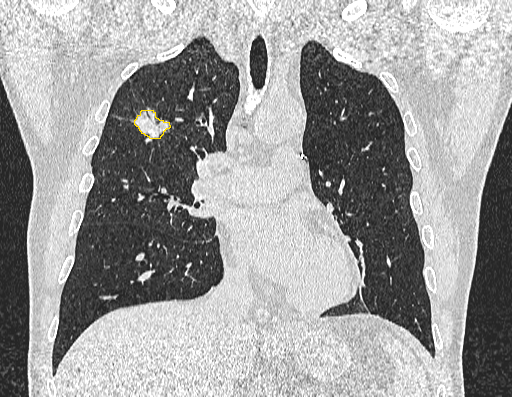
Chest CT, coronal reconstruction, lung window (level -500, width 1500 HU).
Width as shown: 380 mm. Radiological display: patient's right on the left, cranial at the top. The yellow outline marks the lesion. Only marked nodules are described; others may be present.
- Findings: This plane shows a solid nodule of about 26 x 20 mm in the right upper lobe.